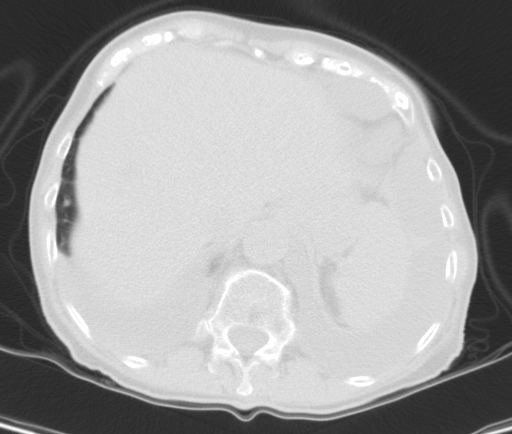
Thoracic CT, transverse slice, lung window.
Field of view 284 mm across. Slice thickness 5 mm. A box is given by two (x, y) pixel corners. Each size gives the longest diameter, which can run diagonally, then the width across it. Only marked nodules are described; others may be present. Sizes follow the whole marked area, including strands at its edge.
An irregular mass or group of merging nodules is seen in the right lung, posteriorly; it measures about 85 by 64 mm on this slice. Its bounding box is (63, 251)-(213, 354).